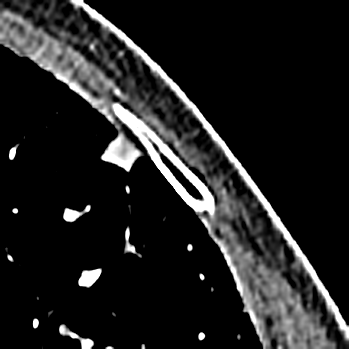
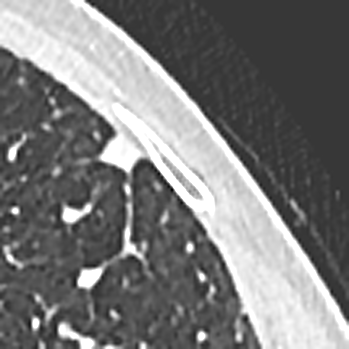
CT of the chest, multiplanar views of a pulmonary nodule.
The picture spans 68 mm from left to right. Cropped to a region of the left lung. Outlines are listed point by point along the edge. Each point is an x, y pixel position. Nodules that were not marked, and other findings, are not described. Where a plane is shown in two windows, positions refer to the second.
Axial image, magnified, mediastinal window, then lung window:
A solid pulmonary nodule is seen in the left lung, in contact with the chest wall pleura; it measures about 9 x 7 mm on this slice. Outline: (114, 136) (104, 146) (101, 160) (132, 169) (143, 152) (130, 139).
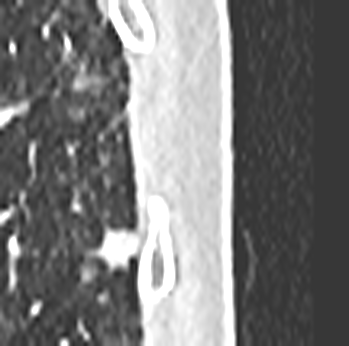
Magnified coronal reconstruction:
This plane shows a solid pulmonary nodule of about 8 mm in the left lung. Its edge follows (109, 231) (103, 243) (104, 261) (109, 268) (126, 268) (134, 259) (136, 239) (130, 231).
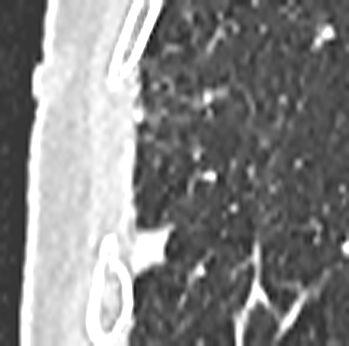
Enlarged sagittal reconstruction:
Solid pulmonary nodule in the left lung, about 9 x 7 mm. Outline: (141, 231) (134, 267) (155, 268) (163, 260) (166, 233).
Conclusion: Solid pulmonary nodule in the left lung. It measures 9 x 7 mm on its widest slice and 8 mm from top to bottom, volume about 240 mm³.